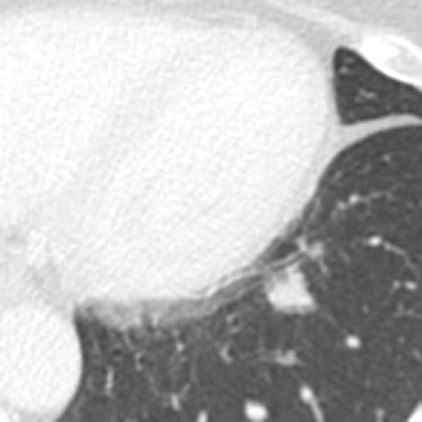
Thoracic CT, enlarged transverse slice, lung window (level -600, width 1600 HU).
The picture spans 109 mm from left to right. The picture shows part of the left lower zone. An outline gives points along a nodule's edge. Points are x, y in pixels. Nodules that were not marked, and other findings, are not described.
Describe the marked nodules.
This slice shows two pulmonary nodules. (1) Solid nodule, 13 x 13 mm, in the left lower lung, outline 292,265 271,286 268,301 280,310 315,310 316,304 299,264. (2) Solid nodule, 8 x 5 mm, in the lower zone of the left lung, outline 298,241 300,252 316,261 322,260 328,248 321,242 310,247 306,239.